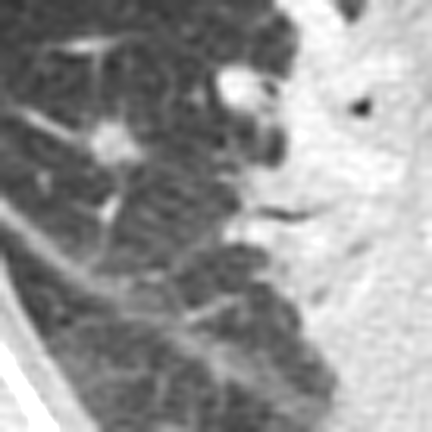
CT of the chest, series of three magnified axial images, cranial to caudal, lung window (level -500, width 1500 HU).
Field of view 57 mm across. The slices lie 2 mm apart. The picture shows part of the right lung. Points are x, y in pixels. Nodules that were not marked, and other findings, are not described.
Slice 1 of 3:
A solid nodule is seen in the right lung; it measures about 7 mm on this slice. It is dense throughout, with no ground-glass part. Location on the image: (117, 145).
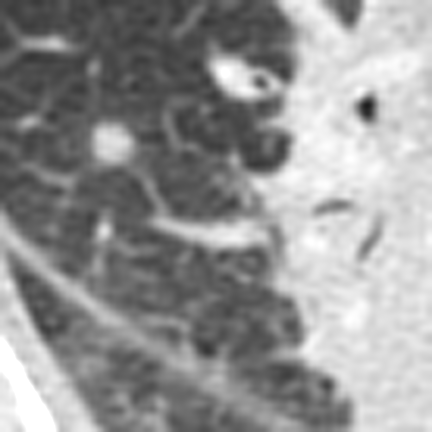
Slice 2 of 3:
Solid nodule in the right lung, about 6 mm. Position: (116, 149).
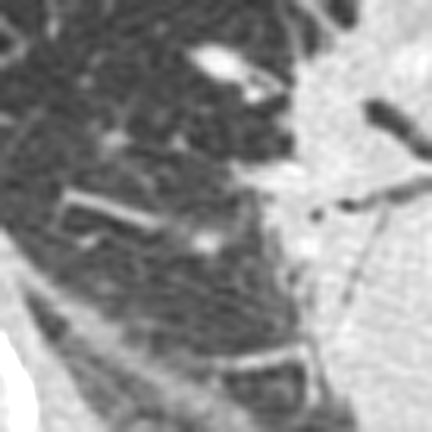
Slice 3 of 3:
This slice shows a solid nodule of about 3 mm in the right lung. Location on the image: (120, 143).
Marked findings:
Solid nodule in the right lung, up to 7 mm on these images.